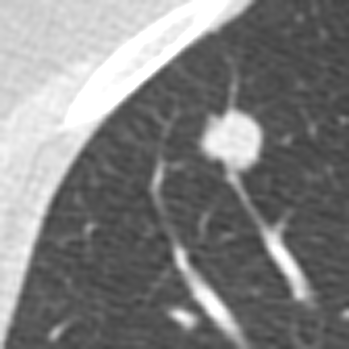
CT of the chest, magnified axial slice, lung window (level -600, width 1500 HU).
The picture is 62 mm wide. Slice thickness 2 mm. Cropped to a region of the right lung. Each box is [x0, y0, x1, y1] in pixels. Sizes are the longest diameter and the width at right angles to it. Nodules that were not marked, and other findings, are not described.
Findings: This slice shows a solid nodule of about 12 by 11 mm in the right lung. It is of uniform soft-tissue density and hides the vessels within it. It lies within [204, 112, 261, 173].
Summary: Right lung: solid nodule, 12 mm.